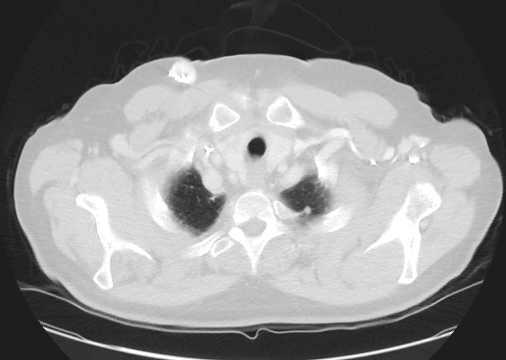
Thoracic CT, contrast-enhanced, transverse slice, lung window (level -450, width 1500 HU).
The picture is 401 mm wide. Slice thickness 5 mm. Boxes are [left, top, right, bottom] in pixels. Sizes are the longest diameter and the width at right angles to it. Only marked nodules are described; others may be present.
FINDINGS: There is a nodule in the left upper lung, measuring about 7 mm. Location on the image: [304, 207, 311, 215].
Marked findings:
Left upper lung: nodule, mean diameter 7 mm.